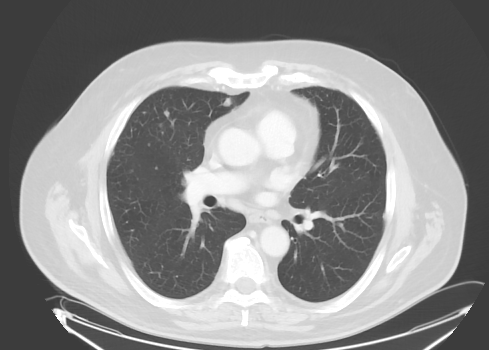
CT of the lungs, axial image, lung window settings.
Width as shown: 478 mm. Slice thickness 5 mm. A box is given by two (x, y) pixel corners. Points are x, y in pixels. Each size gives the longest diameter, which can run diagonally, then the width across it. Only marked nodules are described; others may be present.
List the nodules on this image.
This slice shows five pulmonary nodules. (1) Pulmonary nodule, 4 mm, in the right mid zone, anterior, peripheral, at (144, 112). (2) Pulmonary nodule, 6 by 4 mm, in the mid zone of the right lung, anteriorly, away from the chest wall, at (148, 144). (3) 4 mm pulmonary nodule in the right mid zone, surrounded by aerated lung, at (156, 168). (4) Pulmonary nodule, 8 by 6 mm, in the mid zone of the right lung, anterior, surrounded by aerated lung, at (166, 112). (5) 12 by 9 mm pulmonary nodule in the right mid lung, anteriorly, abutting the mediastinal or hilar structures, within (222, 97)-(231, 106).